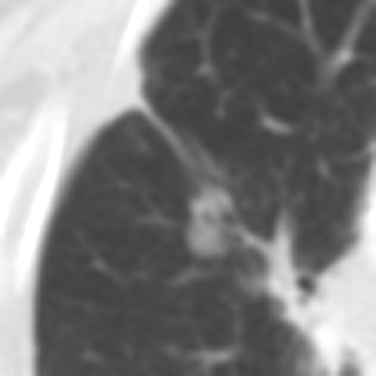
CT of the lungs, enlarged transverse slice, lung window.
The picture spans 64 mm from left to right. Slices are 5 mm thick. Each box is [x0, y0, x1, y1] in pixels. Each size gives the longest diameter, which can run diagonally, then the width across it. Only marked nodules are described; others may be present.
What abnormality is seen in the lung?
Nodule in the lung, about 14 by 8 mm.
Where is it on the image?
Position: [190, 190, 232, 270].